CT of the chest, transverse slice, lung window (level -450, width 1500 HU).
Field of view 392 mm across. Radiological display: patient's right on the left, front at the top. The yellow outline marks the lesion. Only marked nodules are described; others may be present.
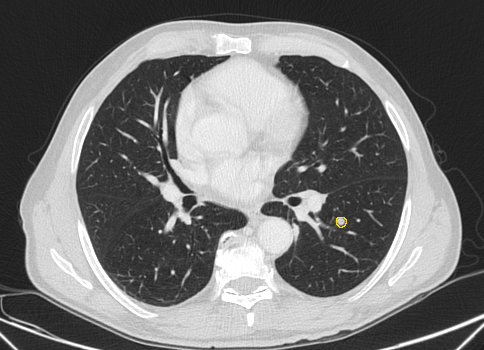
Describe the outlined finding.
This slice shows a round lung nodule of about 7 mm in the left mid lung, surrounded by aerated lung.